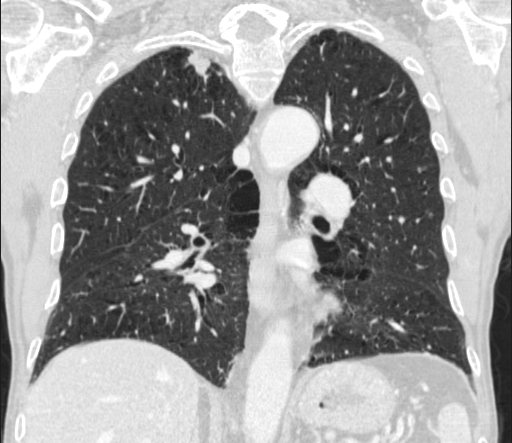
Thoracic CT, coronal reformatted image, lung window (level -450, width 1500 HU).
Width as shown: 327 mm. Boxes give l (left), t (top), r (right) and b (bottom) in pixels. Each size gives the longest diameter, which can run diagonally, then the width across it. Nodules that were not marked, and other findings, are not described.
Description: This plane shows a solid nodule of about 1.6 x 1.3 cm in the right apical lung. It is dense throughout, with no ground-glass part. Location on the image: l=189, t=52, r=210, b=74.
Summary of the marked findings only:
1.6 cm solid nodule in the right apical zone.